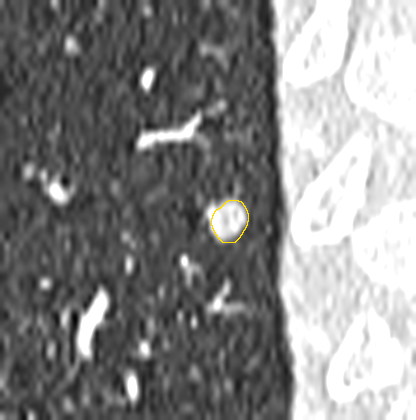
CT of the chest, sagittal reformat, magnified, lung window.
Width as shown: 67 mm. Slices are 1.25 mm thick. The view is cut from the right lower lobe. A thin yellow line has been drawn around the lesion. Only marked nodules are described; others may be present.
This plane shows a solid lung nodule of about 7 by 5 mm in the right lower lobe. It is dense throughout, with no ground-glass part.